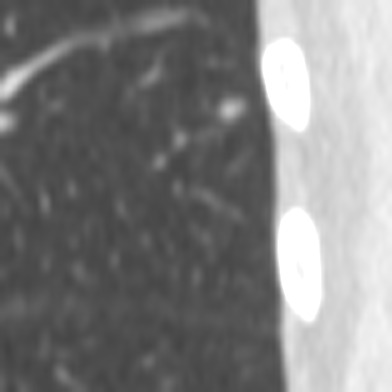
CT of the chest, targeted coronal reformatted image, lung window (level -600, width 1500 HU).
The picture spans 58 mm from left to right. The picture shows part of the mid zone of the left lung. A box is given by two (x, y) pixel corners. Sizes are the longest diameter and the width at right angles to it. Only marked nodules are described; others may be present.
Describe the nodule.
There is a lung nodule in the left mid zone, measuring about 4 mm.
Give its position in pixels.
It lies within (218, 101)-(246, 121).